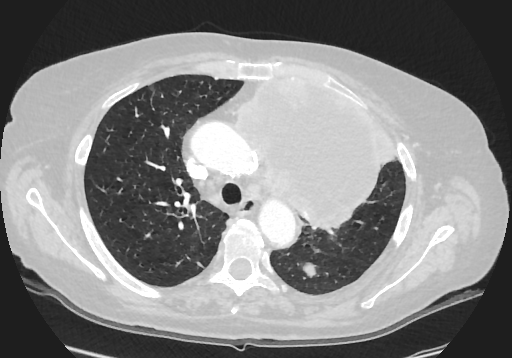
CT of the chest with intravenous contrast, axial slice, lung window (level -450, width 1500 HU).
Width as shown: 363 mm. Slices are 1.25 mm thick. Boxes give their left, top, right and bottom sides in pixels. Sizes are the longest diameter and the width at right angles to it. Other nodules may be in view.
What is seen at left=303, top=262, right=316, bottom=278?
Solid nodule in the left lung, posterior, about 12 x 9 mm.